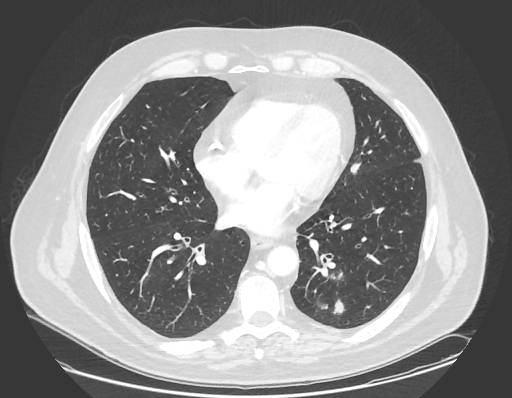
Chest CT, an overview slice, then enlarged views.
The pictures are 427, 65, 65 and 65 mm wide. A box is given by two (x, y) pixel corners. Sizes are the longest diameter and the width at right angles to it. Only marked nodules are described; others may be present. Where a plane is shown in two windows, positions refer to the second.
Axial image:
This slice shows at least four nodules. (1) 6 mm solid lung nodule in the left lung, posterior, within (322, 304)-(328, 309). (2) 11 x 6 mm cluster of touching nodules or irregular nodule in the left lower lobe, posteriorly, within (331, 271)-(343, 279). (3) 13 x 7 mm solid lung nodule in the left lower lobe, posteriorly, peripheral, within (334, 299)-(342, 314). (4) Solid lung nodule, 10 x 8 mm, in the lower zone of the left lung, within (350, 163)-(359, 175).
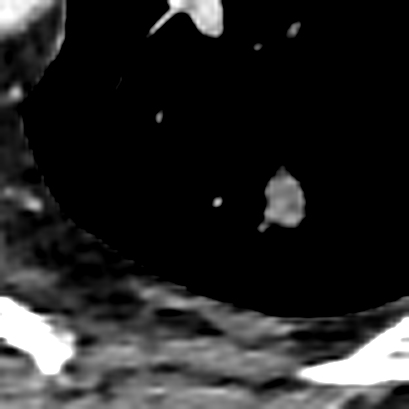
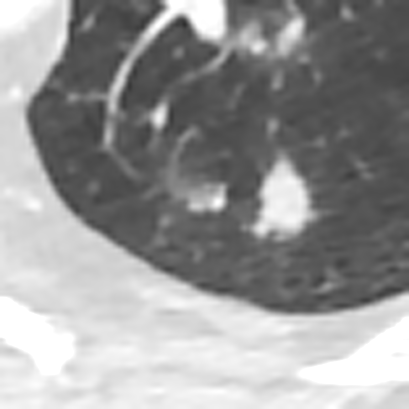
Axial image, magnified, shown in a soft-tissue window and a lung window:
At least three nodules are seen on this slice. (1) Solid lung nodule, 6 mm, in the left lung, within (194, 184)-(229, 214). (2) Irregular nodule or cluster of touching nodules, 11 x 7 mm, in the left lung, within (241, 13)-(306, 56). (3) Solid lung nodule, 13 x 7 mm, in the left lower lobe, subpleural, within (257, 160)-(303, 240).
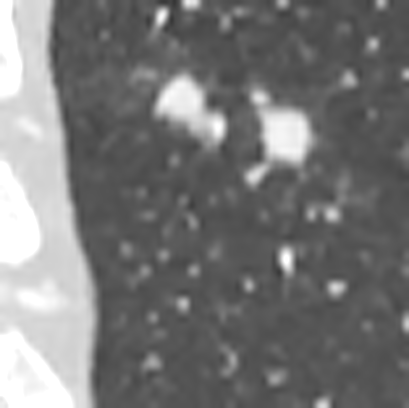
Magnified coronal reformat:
Two nodules are seen on this plane. (1) 12 x 8 mm solid lung nodule in the left lung, within (155, 71)-(209, 132). (2) 10 x 8 mm solid lung nodule in the left lower lobe, within (265, 110)-(310, 164).
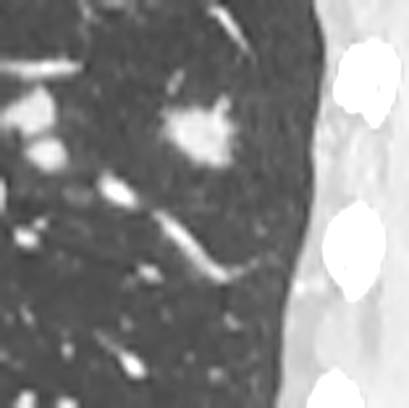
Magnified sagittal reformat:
Two nodules are seen on this plane. (1) Solid lung nodule, 13 x 9 mm, in the left lung, within (3, 94)-(71, 172). (2) 13 x 9 mm solid lung nodule in the left lower lobe, within (159, 110)-(236, 164).
Conclusion: Multiple pulmonary nodules in the left lung.